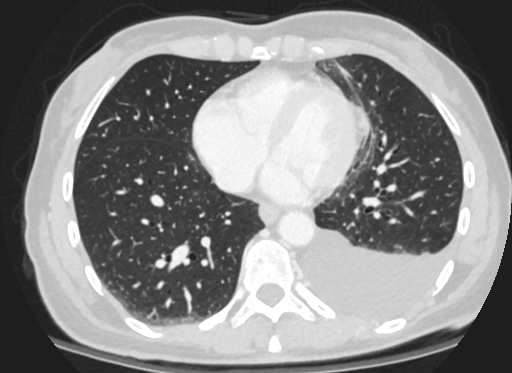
Chest CT with intravenous contrast, transverse slice, lung window.
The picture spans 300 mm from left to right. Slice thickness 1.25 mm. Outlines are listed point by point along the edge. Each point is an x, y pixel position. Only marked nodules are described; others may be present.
Description: This slice shows a solid mass of about 23 x 8 mm in the left lung. It is larger on the slices above. Outline: (356, 106) (355, 115) (360, 144) (364, 138) (367, 138) (370, 124) (364, 110) (359, 106).